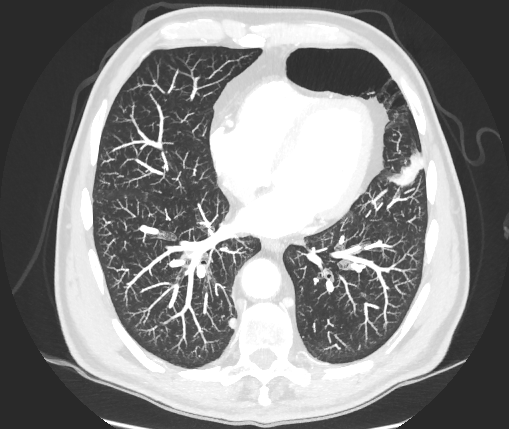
Chest CT, axial MIP over 9 mm, lung window.
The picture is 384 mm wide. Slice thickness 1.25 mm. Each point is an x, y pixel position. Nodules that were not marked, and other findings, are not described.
Description: A solid lung nodule is seen in the right lower lobe, posteriorly; it measures about 9 x 7 mm on this projection. Location on the image: (233, 322).
Conclusion: Solid lung nodule in the right lower lobe, mean diameter 8 mm.